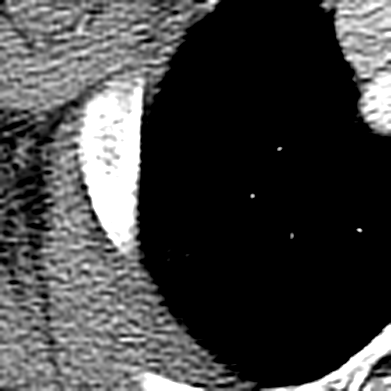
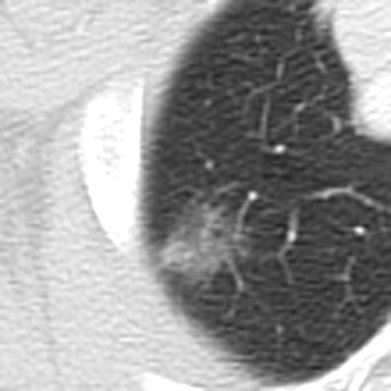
CT of the chest, targeted transverse slice, shown in a soft-tissue window and a lung window.
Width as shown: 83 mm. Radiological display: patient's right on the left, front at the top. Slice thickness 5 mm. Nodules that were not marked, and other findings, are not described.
- Findings: There is a pulmonary nodule, measuring about 1.9 x 1.7 cm.
- Impression: Pulmonary nodule in the lung, 1.9 cm.